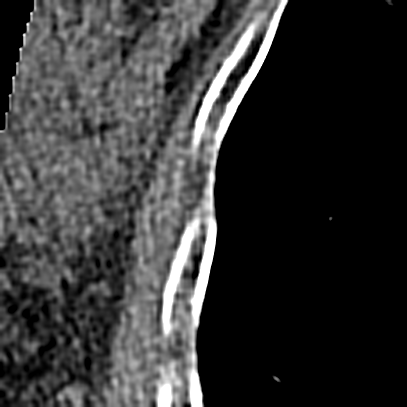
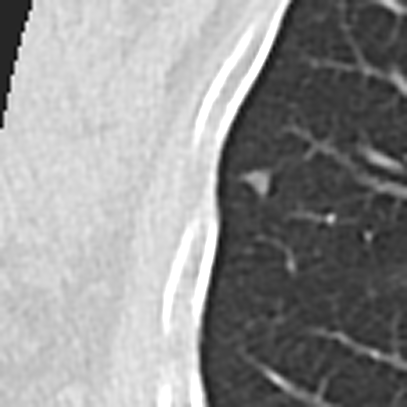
Thoracic CT, magnified transverse slice, mediastinal window, then lung window.
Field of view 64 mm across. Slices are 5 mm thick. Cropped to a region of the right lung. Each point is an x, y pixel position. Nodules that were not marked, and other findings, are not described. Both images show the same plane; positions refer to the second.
{"findings": "Lung nodule in the right lung, subpleural, about 5 mm.", "position": "(258, 182).", "impression": "5 mm lung nodule in the right lung."}